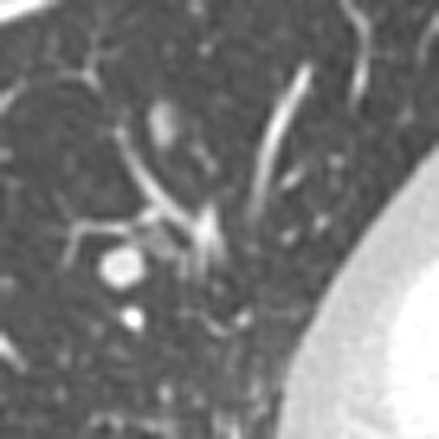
Thoracic CT, enlarged axial slice, lung window (level -600, width 1600 HU).
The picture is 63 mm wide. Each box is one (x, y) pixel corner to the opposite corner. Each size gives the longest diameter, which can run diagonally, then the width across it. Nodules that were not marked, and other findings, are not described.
Description: There are two pulmonary nodules on this slice. (1) 8 mm nodule, surrounded by aerated lung, within (97, 245) to (154, 296). (2) 6 by 4 mm solid nodule, within (149, 110) to (173, 147).
IMPRESSION: Two pulmonary nodules, the largest 8 mm on this slice.